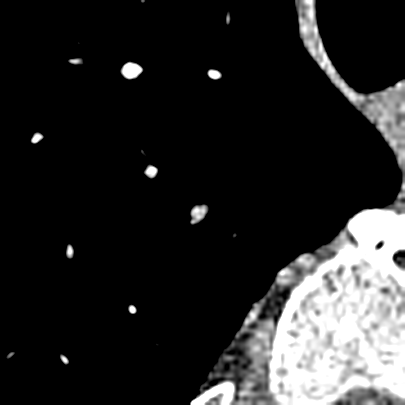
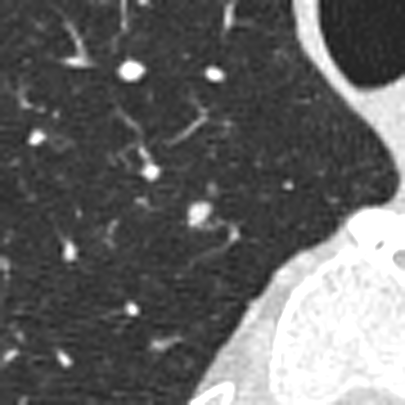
CT of the chest, multiplanar views of a nodule.
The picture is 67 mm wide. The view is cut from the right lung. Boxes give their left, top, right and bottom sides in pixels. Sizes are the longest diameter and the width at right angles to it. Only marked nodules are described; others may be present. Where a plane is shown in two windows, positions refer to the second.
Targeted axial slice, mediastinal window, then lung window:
This slice shows a nodule of about 5 mm in the right lung, away from the chest wall. Position: left=189, top=203, right=215, bottom=228.
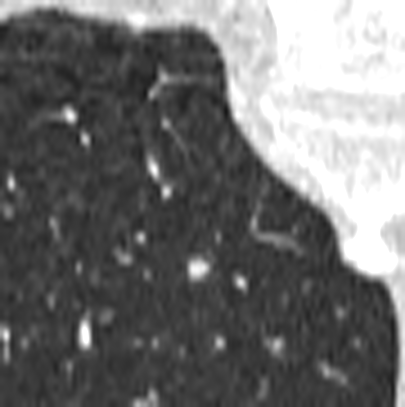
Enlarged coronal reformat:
The nodule measures about 4 mm here. Position: left=190, top=256, right=212, bottom=278.
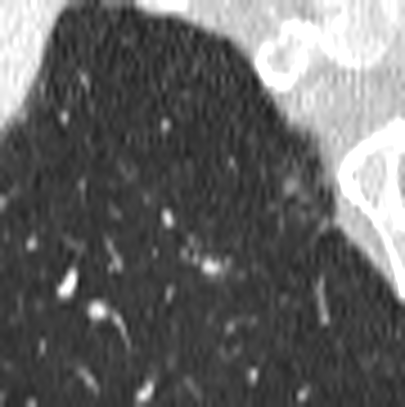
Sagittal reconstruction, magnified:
About 4 mm here. It lies within left=203, top=256, right=225, bottom=278.
Conclusion: Nodule in the right lung. It has a volume of about 44 mm³ and a craniocaudal extent of 4 mm.